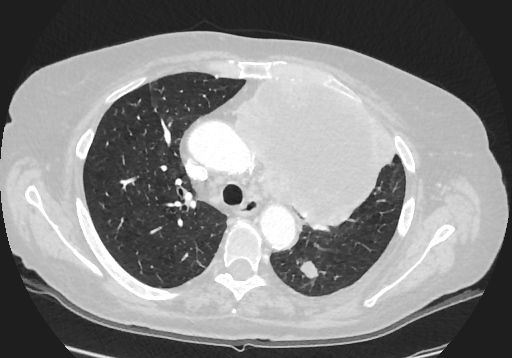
CT of the chest, transverse slice, lung window.
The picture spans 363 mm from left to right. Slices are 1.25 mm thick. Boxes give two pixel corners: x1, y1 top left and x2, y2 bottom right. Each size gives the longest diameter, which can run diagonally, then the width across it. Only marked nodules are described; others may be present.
- Findings: This slice shows a solid nodule of about 1.3 x 1.2 cm in the left lung, posterior.
- Appearance: It is dense throughout, with no ground-glass part.
- Position: Its bounding box is x1=301 y1=261 x2=318 y2=278.